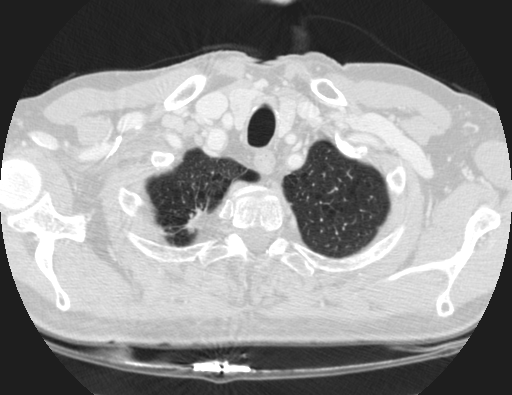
CT of the lungs with intravenous contrast, transverse slice, lung window settings.
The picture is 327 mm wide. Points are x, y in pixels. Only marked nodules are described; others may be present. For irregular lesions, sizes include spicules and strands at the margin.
There is a lobulated or irregular solid lung nodule in the right upper lobe, posteriorly, measuring about 19 x 13 mm. Position: (197, 222).